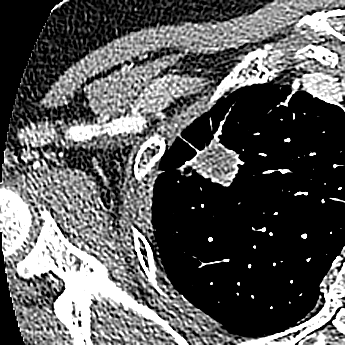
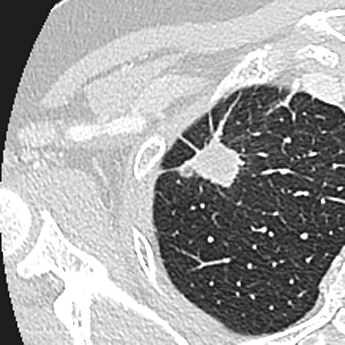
CT of the chest, multiplanar views of a nodule.
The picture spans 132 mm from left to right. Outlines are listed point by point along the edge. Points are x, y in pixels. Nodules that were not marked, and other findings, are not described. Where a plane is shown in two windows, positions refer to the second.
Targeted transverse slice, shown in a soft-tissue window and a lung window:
There is a solid nodule in the lung, peripheral, measuring about 22 x 20 mm. It is of soft-tissue attenuation, about 80 HU. Its outline runs through (214, 138) (185, 166) (200, 177) (226, 189) (235, 179) (238, 167) (243, 164) (234, 150) (227, 149).
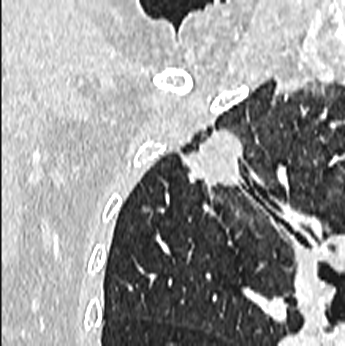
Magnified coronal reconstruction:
The nodule measures about 23 x 22 mm here. Outline: (231, 131) (216, 131) (199, 150) (185, 158) (185, 162) (196, 170) (204, 185) (215, 185) (217, 182) (229, 182) (240, 178) (238, 161) (243, 157) (243, 147) (236, 134).
Conclusion: Solid nodule in the lung. It measures 22 x 20 mm on its widest slice and 21 mm from top to bottom, volume about 3.5 mL.